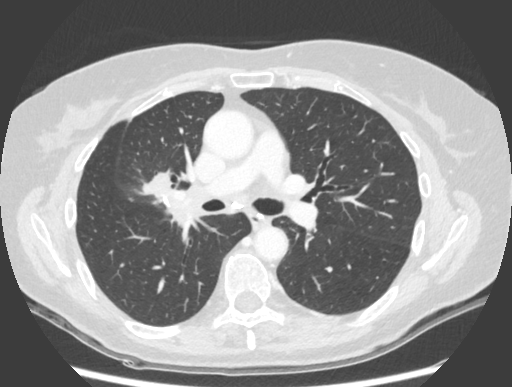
CT of the lungs, contrast-enhanced, transverse slice, lung window settings.
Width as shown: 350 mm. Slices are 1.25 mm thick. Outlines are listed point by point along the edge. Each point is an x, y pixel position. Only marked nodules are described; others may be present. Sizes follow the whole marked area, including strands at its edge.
FINDINGS: This slice shows a solid mass of about 40 by 26 mm in the mid zone of the right lung, against the mediastinum or hilum. Its outline runs through 168,169 144,183 142,190 158,199 168,196 169,210 182,226 187,215 183,204 168,196 173,184 172,174.